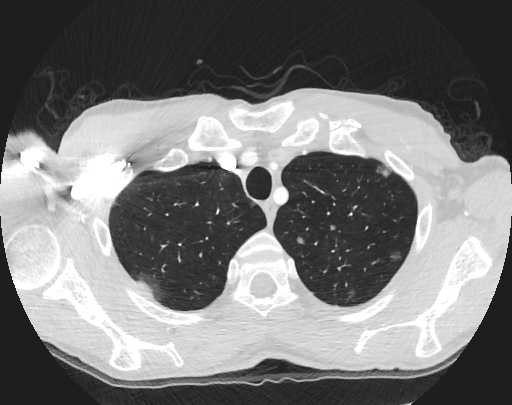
CT of the chest with intravenous contrast, axial image at the level of the upper lung zones, lung window (level -450, width 1500 HU).
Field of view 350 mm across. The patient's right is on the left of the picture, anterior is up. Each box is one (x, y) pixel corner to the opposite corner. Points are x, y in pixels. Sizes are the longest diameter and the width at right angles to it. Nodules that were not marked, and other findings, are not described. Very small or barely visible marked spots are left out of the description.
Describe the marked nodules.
This slice shows at least three nodules. (1) 7 x 4 mm nodule in the left upper lung, surrounded by aerated lung, within (297, 237) to (304, 244). (2) Nodule, 4 mm, in the upper zone of the left lung, away from the chest wall, at (332, 227). (3) 11 x 9 mm nodule in the left upper zone, anterior, abutting the pleura, within (376, 164) to (391, 177).